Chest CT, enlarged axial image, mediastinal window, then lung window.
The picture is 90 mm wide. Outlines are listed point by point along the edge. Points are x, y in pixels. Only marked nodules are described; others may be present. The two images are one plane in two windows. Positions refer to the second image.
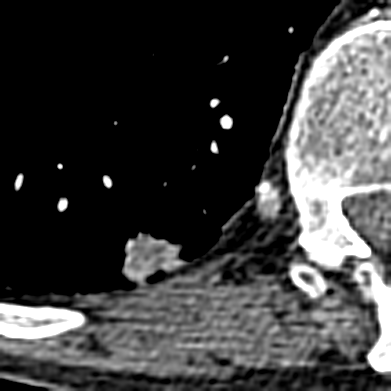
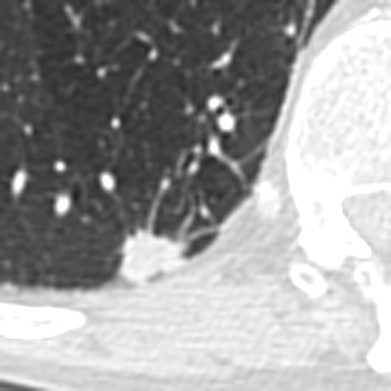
Description: A solid nodule is seen in the lung; it measures about 18 x 13 mm on this slice. It is of uniform soft-tissue density and hides the vessels within it. It is of soft-tissue attenuation, about 30 HU. Outline: 116,280 121,285 146,285 175,274 190,262 187,244 157,232 130,233 123,245.
Summary: 18 mm solid nodule in the lung.